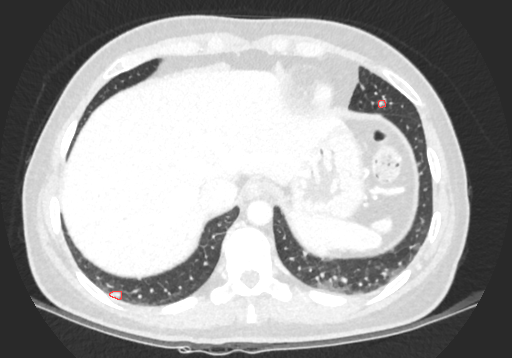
CT of the lungs, transverse slice, lung window settings.
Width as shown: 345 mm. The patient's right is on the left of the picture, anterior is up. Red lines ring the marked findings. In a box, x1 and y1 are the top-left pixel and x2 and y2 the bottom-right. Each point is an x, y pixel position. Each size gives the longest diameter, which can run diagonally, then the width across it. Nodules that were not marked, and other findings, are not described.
On this image: This slice shows two pulmonary nodules. (1) Nodule, 7 x 4 mm, in the basal zone of the right lung, posterior, in contact with the chest wall pleura, within x1=110 y1=292 x2=120 y2=298. (2) 4 mm nodule in the left basal lung, anteriorly, at (381, 103).
IMPRESSION: Multiple pulmonary nodules in both lungs, up to 7 mm here.